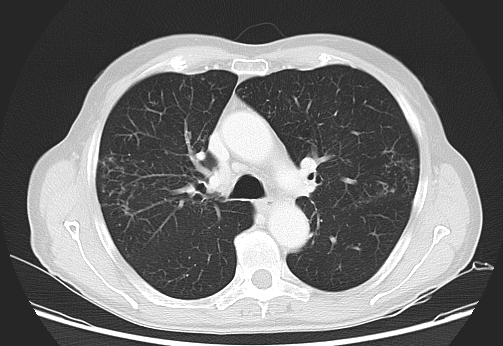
Thoracic CT with intravenous contrast, axial slice through the upper lungs, lung window settings.
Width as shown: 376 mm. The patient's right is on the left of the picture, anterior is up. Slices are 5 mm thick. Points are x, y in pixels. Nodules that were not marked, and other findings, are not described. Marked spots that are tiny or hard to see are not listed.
- Findings: This slice shows at least four nodules. (1) 4 mm nodule in the upper zone of the right lung, subpleural, at (103, 190). (2) 4 mm nodule in the right upper lung, peripheral, at (104, 163). (3) Nodule, 4 mm, in the right upper lung, subpleural, at (110, 159). (4) 4 mm nodule in the left upper lung, surrounded by aerated lung, at (392, 189).
- Impression: Multiple pulmonary nodules in both lungs, up to 4 mm here.